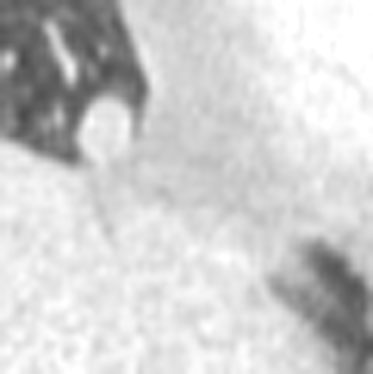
CT of the lungs, targeted coronal reformat, lung window settings.
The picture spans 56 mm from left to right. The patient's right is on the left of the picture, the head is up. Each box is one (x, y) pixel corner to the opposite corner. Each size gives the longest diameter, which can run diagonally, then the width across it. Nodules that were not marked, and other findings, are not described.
There is a solid nodule in the lung, measuring about 1.1 x 0.9 cm. It is dense throughout, with no ground-glass part. Location on the image: (81, 94) to (134, 153).